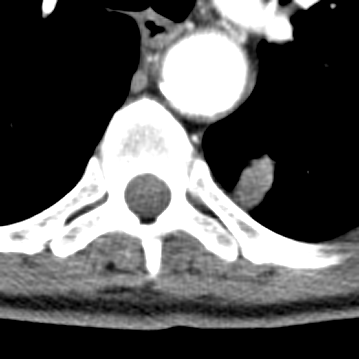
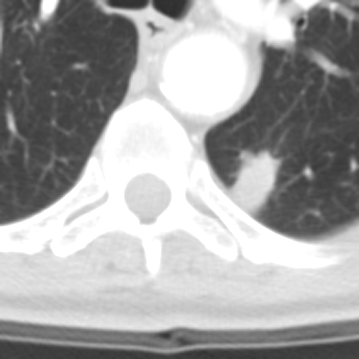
CT of the lungs, targeted transverse slice, mediastinal window, then lung window.
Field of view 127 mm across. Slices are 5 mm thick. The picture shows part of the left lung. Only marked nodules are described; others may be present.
FINDINGS: There is a solid pulmonary nodule in the left lung, measuring about 22 x 16 mm. It is dense throughout, with no ground-glass part.
Summary: Left lung: solid pulmonary nodule, 22 mm.